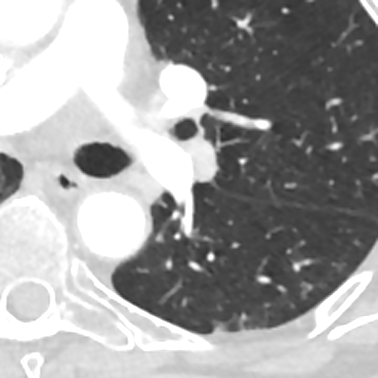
Chest CT, eight magnified axial slices from top to bottom, lung window (level -500, width 1500 HU).
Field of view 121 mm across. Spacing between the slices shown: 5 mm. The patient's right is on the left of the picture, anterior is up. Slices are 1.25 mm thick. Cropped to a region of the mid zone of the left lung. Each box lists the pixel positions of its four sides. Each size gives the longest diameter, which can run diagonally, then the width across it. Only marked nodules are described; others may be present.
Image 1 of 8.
This slice shows a solid lesion of about 14 x 8 mm in the mid zone of the left lung. It lies within left=191, top=139, right=215, bottom=182.
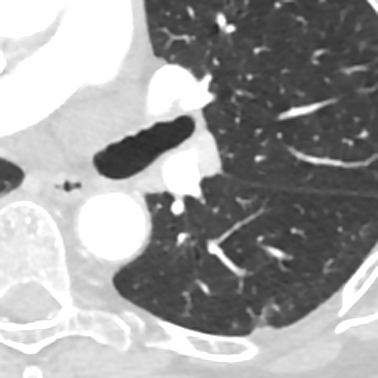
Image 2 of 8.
There is a solid lesion in the left mid zone, measuring about 15 x 7 mm. It lies within left=197, top=130, right=221, bottom=175.
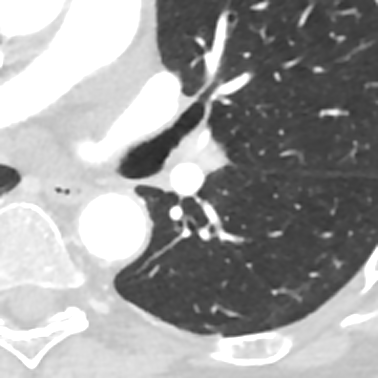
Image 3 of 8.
There is a solid lesion in the left mid zone, measuring about 12 x 10 mm. It lies within left=189, top=143, right=226, bottom=173.
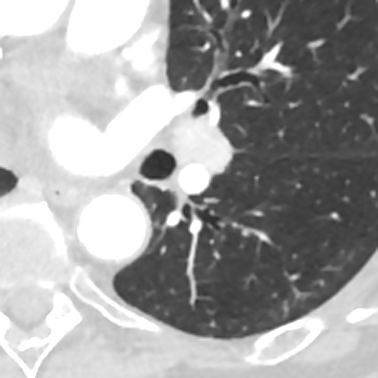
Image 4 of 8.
A solid lesion is seen in the mid zone of the left lung, abutting the mediastinal or hilar structures; it measures about 22 x 17 mm on this slice. Its bounding box is left=172, top=116, right=232, bottom=173.
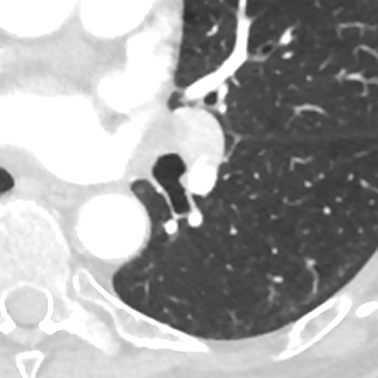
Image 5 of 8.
This slice shows a solid lesion of about 22 x 17 mm in the left mid zone, abutting the mediastinal or hilar structures. Its bounding box is left=174, top=109, right=226, bottom=168.
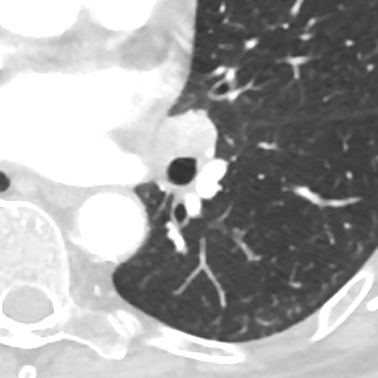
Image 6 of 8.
Solid lesion in the mid zone of the left lung, against the mediastinum or hilum, about 19 x 15 mm. It is of uniform soft-tissue density and hides the vessels within it. Position: left=162, top=113, right=217, bottom=161.
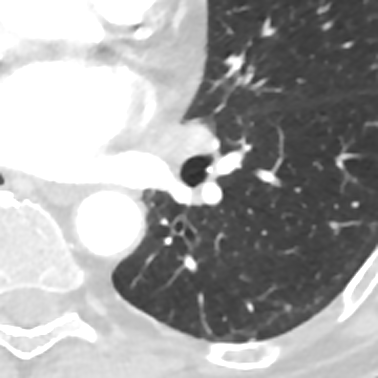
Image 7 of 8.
A solid lesion is seen in the left mid lung; it measures about 14 x 13 mm on this slice. It lies within left=174, top=126, right=211, bottom=163.
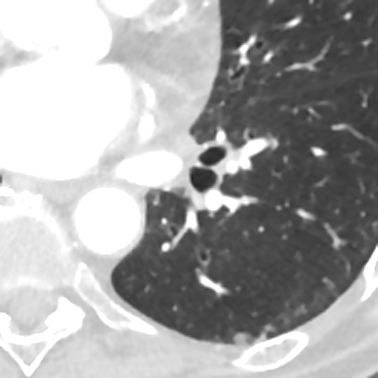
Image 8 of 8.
This slice shows a solid lesion of about 7 mm in the left mid zone. Its bounding box is left=176, top=137, right=196, bottom=154.
Summary: Solid lesion in the left mid zone, up to 22 mm on these images.